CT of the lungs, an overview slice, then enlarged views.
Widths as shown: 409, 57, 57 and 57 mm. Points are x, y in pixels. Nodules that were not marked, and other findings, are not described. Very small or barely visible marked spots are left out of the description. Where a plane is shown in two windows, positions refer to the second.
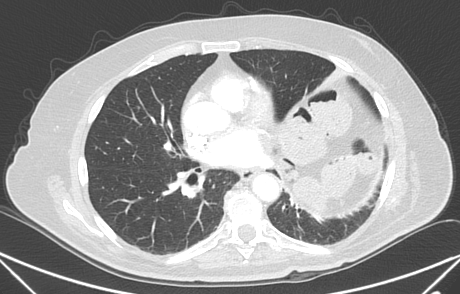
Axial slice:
Two nodules are seen on this slice. (1) Nodule, 3 mm, in the right lung, subpleural, at (96, 146). (2) Nodule, 6 x 4 mm, in the right lung, away from the chest wall, at (214, 185).
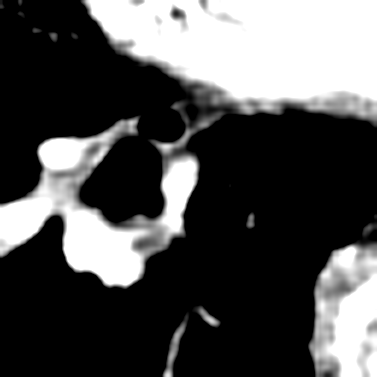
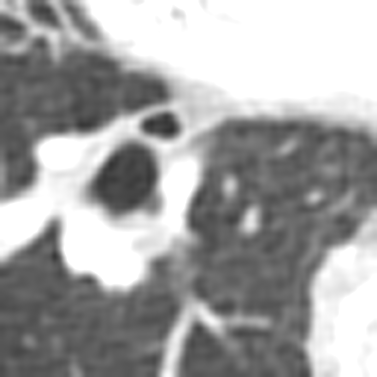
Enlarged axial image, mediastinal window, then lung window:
This slice shows a nodule of about 6 x 4 mm in the lung, away from the chest wall. It lies at (253, 225).
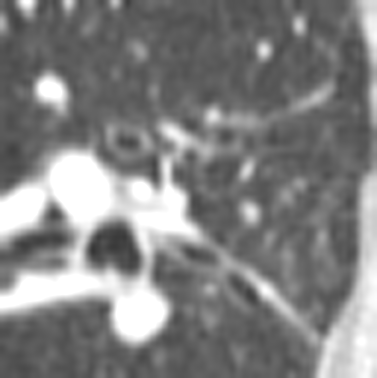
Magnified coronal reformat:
Nodule in the lung, about 4 mm. It lies at (253, 214).
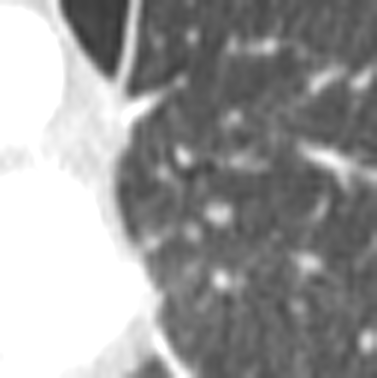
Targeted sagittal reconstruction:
A nodule is seen in the lung; it measures about 4 mm on this plane. It lies at (222, 211).
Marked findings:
Multiple pulmonary nodules in the right lung.